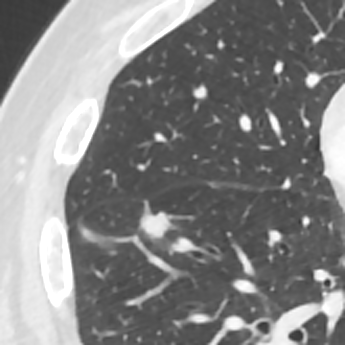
CT of the lungs, series of six magnified axial images, cranial to caudal, lung window settings.
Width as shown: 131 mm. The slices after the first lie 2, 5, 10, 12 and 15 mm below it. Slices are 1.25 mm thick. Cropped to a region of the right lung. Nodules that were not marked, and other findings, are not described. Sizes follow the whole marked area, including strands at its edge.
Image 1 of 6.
A pulmonary nodule is seen in the right lung; it measures about 11 x 11 mm on this slice.
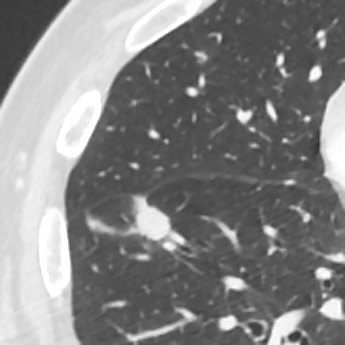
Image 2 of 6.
An irregular mass or group of merging nodules is seen in the right lung; it measures about 32 x 18 mm on this slice.
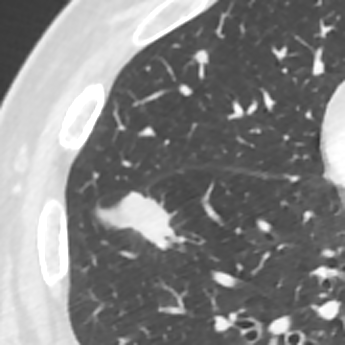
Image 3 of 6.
A lobulated or irregular mass is seen in the right lung, close to the pleura; it measures about 35 x 19 mm on this slice.
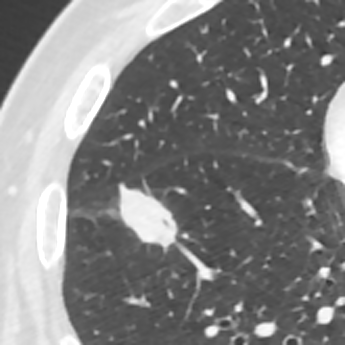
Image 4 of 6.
This slice shows a mass of about 31 x 17 mm in the right lung, subpleural.
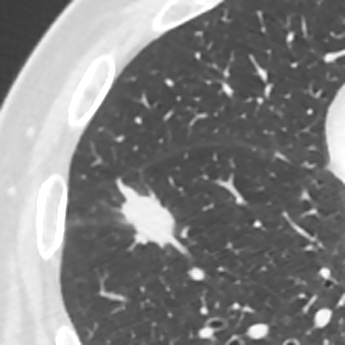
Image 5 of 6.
There is a pulmonary nodule in the right lung, peripheral, measuring about 27 x 17 mm.
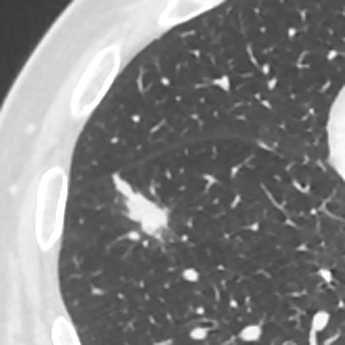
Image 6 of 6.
There is a pulmonary nodule in the right lung, measuring about 18 x 12 mm.
IMPRESSION: Mass in the right lung, up to 35 mm on these images.